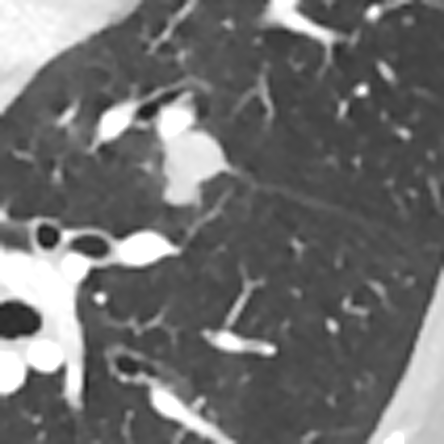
CT of the chest, enlarged transverse slice, lung window settings.
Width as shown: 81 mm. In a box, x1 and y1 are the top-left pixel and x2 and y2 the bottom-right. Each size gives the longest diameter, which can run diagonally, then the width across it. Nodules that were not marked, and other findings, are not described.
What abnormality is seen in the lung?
A solid nodule is seen in the lung, away from the chest wall; it measures about 14 x 12 mm on this slice.
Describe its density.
It is dense throughout, with no ground-glass part.
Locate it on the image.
Position: x1=168 y1=134 x2=229 y2=204.